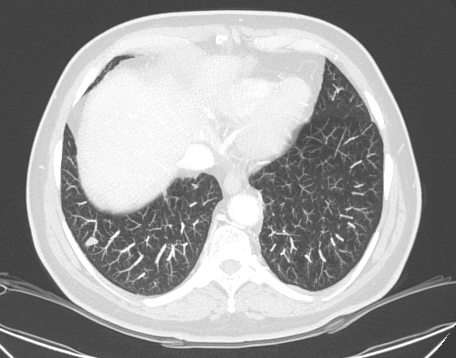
Chest CT, axial maximum intensity projection, 9 mm slab, lung window (level -600, width 1600 HU).
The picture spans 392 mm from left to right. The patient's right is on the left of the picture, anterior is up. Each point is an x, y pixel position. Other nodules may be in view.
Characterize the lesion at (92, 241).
Solid pulmonary nodule in the right lower lobe, posterior, about 1.1 x 0.7 cm.